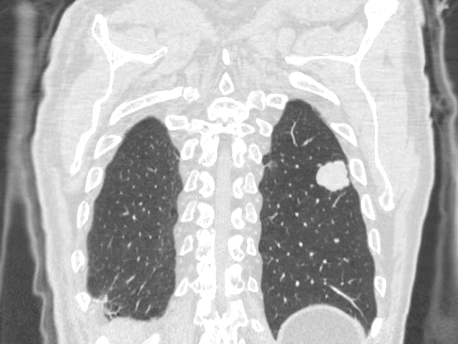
Chest CT, contrast-enhanced, coronal reformat, lung window settings.
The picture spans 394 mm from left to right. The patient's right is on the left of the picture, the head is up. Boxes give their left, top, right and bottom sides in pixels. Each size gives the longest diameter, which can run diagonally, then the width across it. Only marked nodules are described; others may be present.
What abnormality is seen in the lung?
There is a solid lung mass in the left lung, measuring about 2.9 x 2.8 cm.
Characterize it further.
It is dense throughout, with no ground-glass part.
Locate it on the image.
Position: left=317, top=160, right=349, bottom=191.